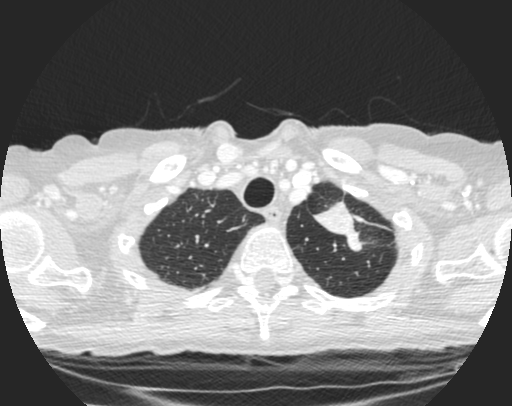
CT of the chest, series of five axial images, cranial to caudal, lung window settings.
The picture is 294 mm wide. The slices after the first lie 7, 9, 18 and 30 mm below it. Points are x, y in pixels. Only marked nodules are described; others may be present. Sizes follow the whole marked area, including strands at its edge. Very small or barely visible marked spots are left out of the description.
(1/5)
There is a solid mass in the upper zone of the left lung, measuring about 3.2 x 1.9 cm. It is larger on the slices below. It lies at (338, 220).
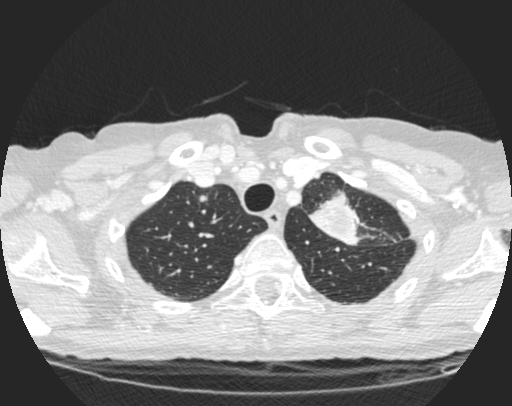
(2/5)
Two lesions are seen on this slice. (1) 0.3 x 0.3 cm nodule in the right apical lung, anteriorly, subpleural, at (203, 198). (2) 3.1 x 2.4 cm solid mass in the upper zone of the left lung, at (336, 219).
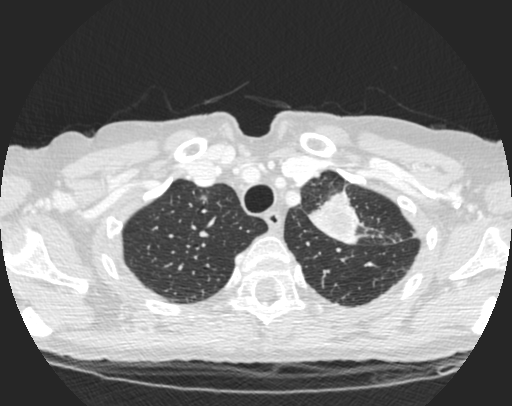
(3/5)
Solid mass in the upper zone of the left lung, about 3.1 x 2.6 cm. It lies at (336, 218).
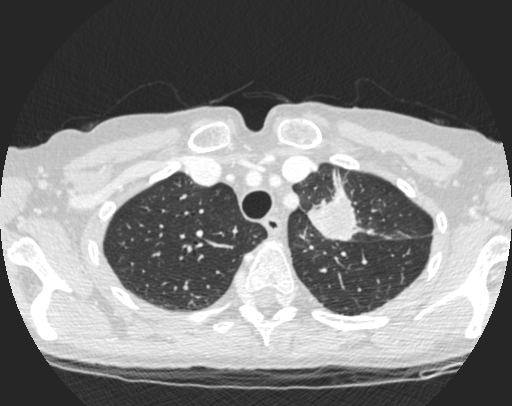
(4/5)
A solid mass is seen in the left upper zone; it measures about 3.2 x 2.7 cm on this slice. Position: (335, 220).
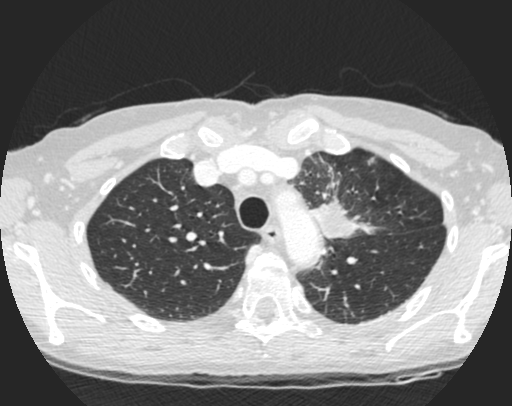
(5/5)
This slice shows two pulmonary nodules. (1) Solid mass, 2.9 x 2.1 cm, in the left upper zone, at (330, 218). (2) 0.4 x 0.3 cm nodule in the left upper lung, anterior, subpleural, at (371, 161).
Summary: These slices show three lesions in both lungs.